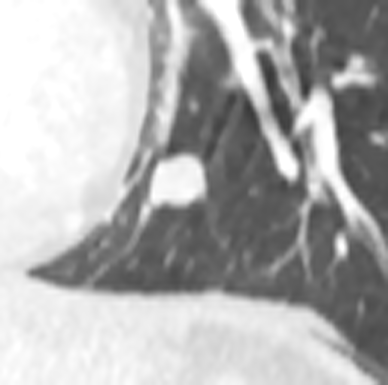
CT of the chest, enlarged sagittal reconstruction, lung window (level -600, width 1600 HU).
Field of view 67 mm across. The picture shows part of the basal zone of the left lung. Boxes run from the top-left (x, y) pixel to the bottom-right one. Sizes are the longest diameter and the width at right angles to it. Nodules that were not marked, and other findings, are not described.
This plane shows a solid nodule of about 10 by 8 mm in the left basal lung. It is of uniform soft-tissue density and hides the vessels within it. Location on the image: (154, 155) to (203, 200).